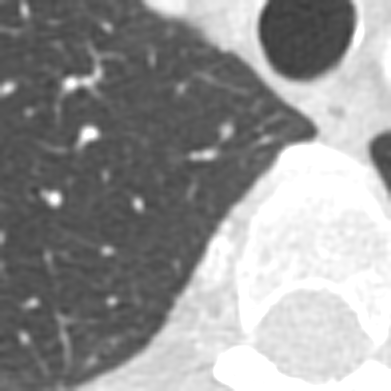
CT of the chest, magnified transverse slice, lung window (level -600, width 1600 HU).
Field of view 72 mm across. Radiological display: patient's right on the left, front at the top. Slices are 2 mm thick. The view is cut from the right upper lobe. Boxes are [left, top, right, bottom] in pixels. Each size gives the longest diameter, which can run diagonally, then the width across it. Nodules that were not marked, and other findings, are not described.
On this image: Lung nodule in the right upper lobe, about 0.3 x 0.3 cm. It lies within [221, 124, 234, 141].